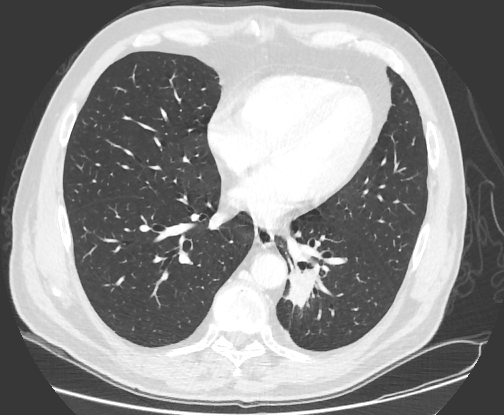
CT of the lungs, contrast-enhanced, axial slice, lung window.
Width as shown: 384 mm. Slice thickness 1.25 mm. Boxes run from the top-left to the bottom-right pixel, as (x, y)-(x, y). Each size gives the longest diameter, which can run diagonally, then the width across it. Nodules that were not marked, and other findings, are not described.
Findings: There is a solid mass in the left lower lobe, posteriorly, measuring about 30 by 19 mm. Location on the image: (289, 271)-(314, 306).